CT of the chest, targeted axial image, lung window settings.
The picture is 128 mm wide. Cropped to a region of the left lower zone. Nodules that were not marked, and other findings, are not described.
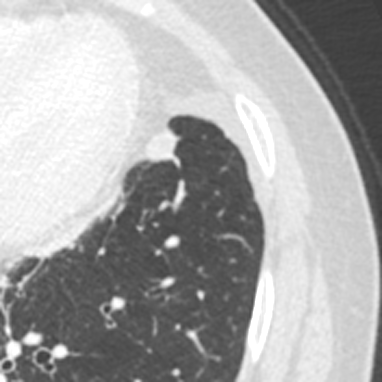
Findings: Solid lesion in the left lower zone, about 13 x 10 mm. It is larger on the slices above.